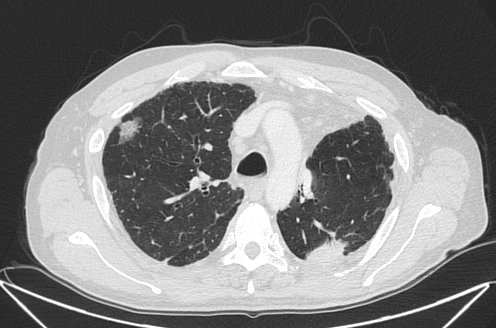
CT of the chest, contrast-enhanced, axial image at the level of the upper lung zones, lung window settings.
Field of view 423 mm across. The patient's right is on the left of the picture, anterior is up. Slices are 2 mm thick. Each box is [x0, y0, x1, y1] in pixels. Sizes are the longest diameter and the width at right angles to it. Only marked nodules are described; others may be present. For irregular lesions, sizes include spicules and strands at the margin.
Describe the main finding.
There is a nodule in the right upper lobe, anterior, in contact with the chest wall pleura, measuring about 25 by 19 mm.
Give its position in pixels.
It lies within [118, 119, 142, 143].